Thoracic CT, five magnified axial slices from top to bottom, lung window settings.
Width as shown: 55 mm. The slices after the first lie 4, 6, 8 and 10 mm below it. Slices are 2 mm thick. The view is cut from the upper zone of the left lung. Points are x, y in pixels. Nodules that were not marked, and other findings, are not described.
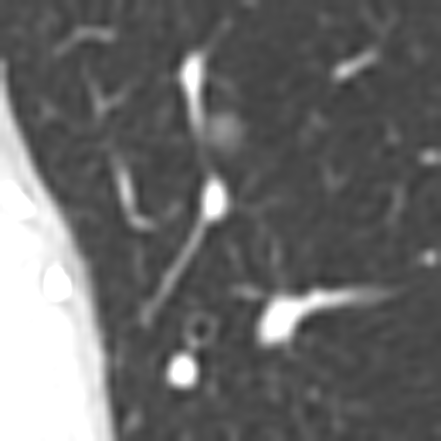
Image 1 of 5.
Solid nodule in the left upper zone, about 5 mm. It is larger on the slices below. Location on the image: (226, 133).
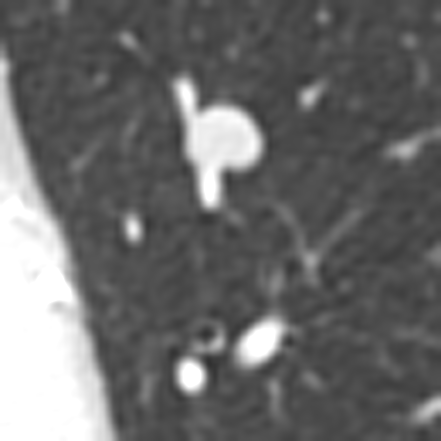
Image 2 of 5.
Solid nodule in the left upper lung, away from the chest wall, about 9 mm. Position: (226, 140).
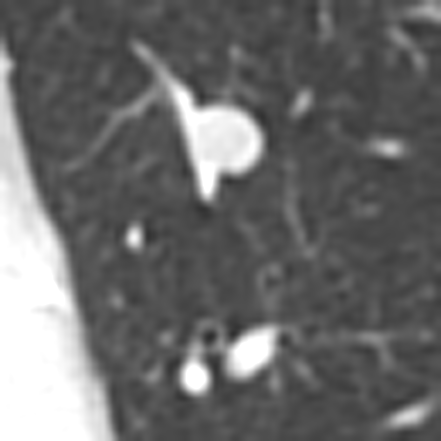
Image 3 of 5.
There is a rounded solid nodule in the left upper zone, surrounded by aerated lung, measuring about 9 mm. It lies at (228, 143).
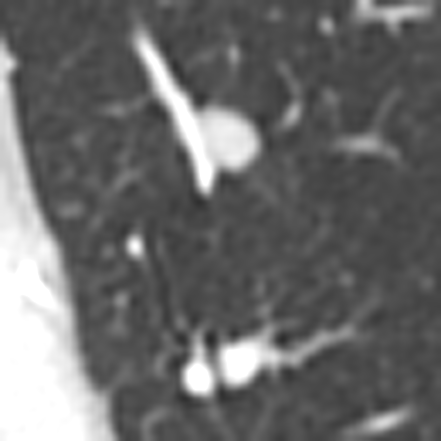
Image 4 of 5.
There is a solid nodule in the left upper zone, measuring about 8 mm. It lies at (234, 144).
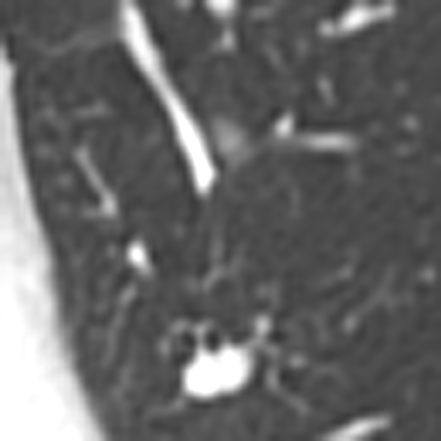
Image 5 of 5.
A solid nodule is seen in the left upper lung; it measures about 6 x 4 mm on this slice. This slice passes near its lower edge. It lies at (231, 144).
Summary: Solid nodule in the left upper lung. It has a volume of about 470 mm³ and a craniocaudal extent of 11 mm.